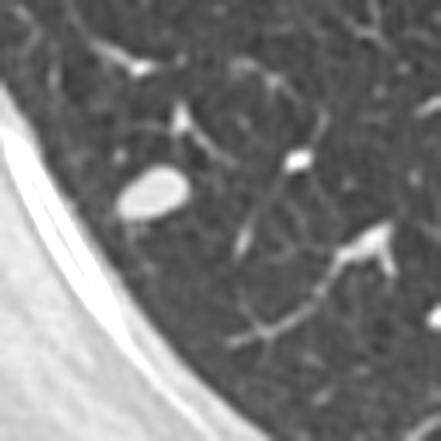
CT of the chest, magnified transverse slice, lung window settings.
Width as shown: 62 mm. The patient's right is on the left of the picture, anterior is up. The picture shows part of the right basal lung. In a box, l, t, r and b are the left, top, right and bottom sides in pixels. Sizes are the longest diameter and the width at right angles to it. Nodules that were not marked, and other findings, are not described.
- Findings: This slice shows a solid pulmonary nodule of about 10 by 6 mm in the basal zone of the right lung, close to the pleura.
- Position: l=123, t=172, r=189, b=219.
- Impression: 10 mm solid pulmonary nodule in the basal zone of the right lung.